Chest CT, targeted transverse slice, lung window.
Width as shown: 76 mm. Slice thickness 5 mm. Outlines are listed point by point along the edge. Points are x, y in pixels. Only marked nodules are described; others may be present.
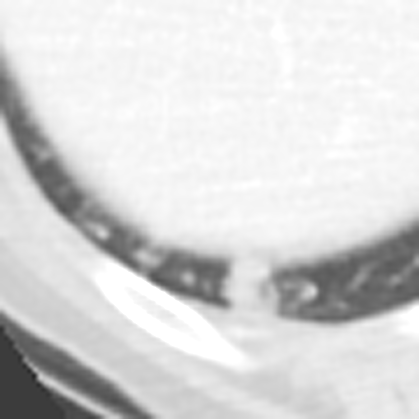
There is a solid nodule in the lung, abutting the pleura, measuring about 12 by 10 mm. It is dense throughout, with no ground-glass part. Its edge follows 229,271 223,285 229,305 257,316 282,314 283,296 274,286 271,270 237,265.